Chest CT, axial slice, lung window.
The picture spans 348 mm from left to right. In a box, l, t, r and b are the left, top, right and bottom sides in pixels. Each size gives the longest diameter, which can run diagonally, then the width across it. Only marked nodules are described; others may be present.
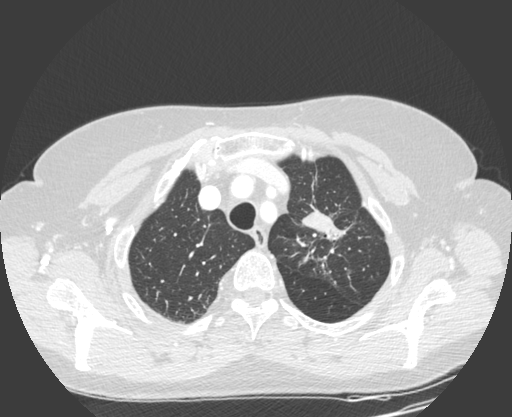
- Findings: A solid lung mass is seen in the left upper lobe; it measures about 29 x 13 mm on this slice.
- Position: l=302, t=212, r=343, b=233.